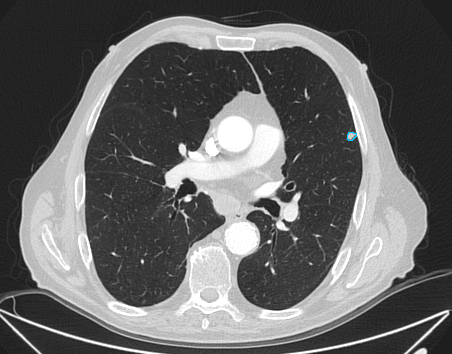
Thoracic CT, contrast-enhanced, transverse slice, lung window settings.
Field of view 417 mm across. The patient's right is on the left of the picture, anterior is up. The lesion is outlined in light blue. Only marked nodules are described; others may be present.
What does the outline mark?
This slice shows a solid nodule of about 7 mm in the left mid lung, in contact with the chest wall pleura.
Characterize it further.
It is dense throughout, with no ground-glass part.